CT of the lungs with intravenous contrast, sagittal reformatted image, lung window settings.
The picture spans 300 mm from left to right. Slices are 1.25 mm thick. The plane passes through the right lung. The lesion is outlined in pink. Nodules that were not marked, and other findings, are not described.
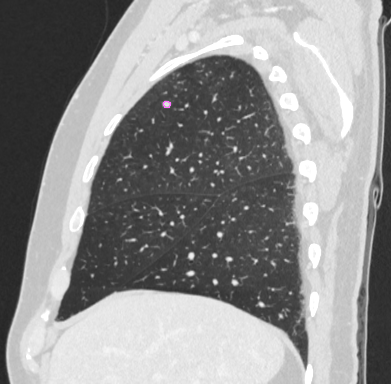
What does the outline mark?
There is a lung nodule in the right upper lobe, anterior, measuring about 0.4 x 0.4 cm.